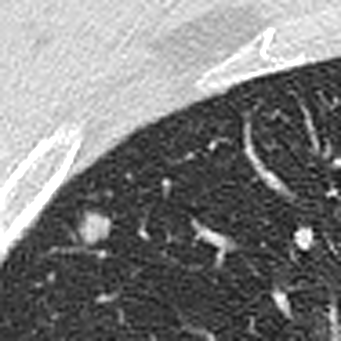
CT of the lungs, targeted transverse slice, lung window settings.
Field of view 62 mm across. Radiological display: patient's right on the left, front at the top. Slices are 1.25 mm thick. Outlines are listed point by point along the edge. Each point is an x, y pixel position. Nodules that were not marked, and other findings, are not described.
This slice shows a solid nodule of about 6 mm in the lung, close to the pleura. Outline: 99,214 89,214 80,223 80,237 90,246 104,241 111,230.